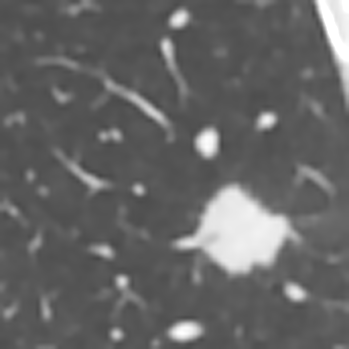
CT of the chest, magnified axial image, lung window settings.
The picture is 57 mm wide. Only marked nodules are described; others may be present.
A solid nodule is seen in the lung; it measures about 13 by 13 mm on this slice.